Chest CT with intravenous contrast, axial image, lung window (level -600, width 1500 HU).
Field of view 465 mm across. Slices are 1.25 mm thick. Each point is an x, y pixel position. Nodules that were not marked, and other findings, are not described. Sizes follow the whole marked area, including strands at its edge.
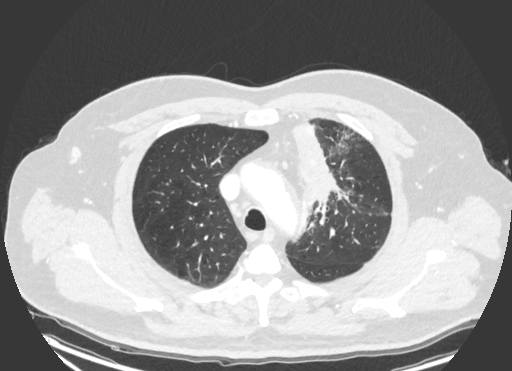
Description: Irregularly shaped solid lesion in the left upper zone, against the mediastinum or hilum, about 10.0 x 4.2 cm. It is of uniform soft-tissue density and hides the vessels within it. Position: (318, 183).
Impression: 10.0 cm solid lesion in the left upper zone.